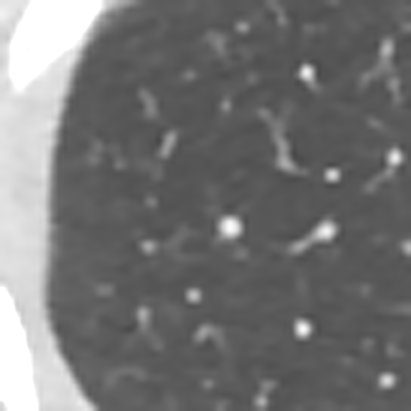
Thoracic CT, targeted axial slice, lung window.
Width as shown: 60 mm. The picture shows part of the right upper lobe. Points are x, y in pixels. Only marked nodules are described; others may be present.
- Findings: A lung nodule is seen in the right upper lobe, away from the chest wall; it measures about 4 mm on this slice.
- Position: (232, 229).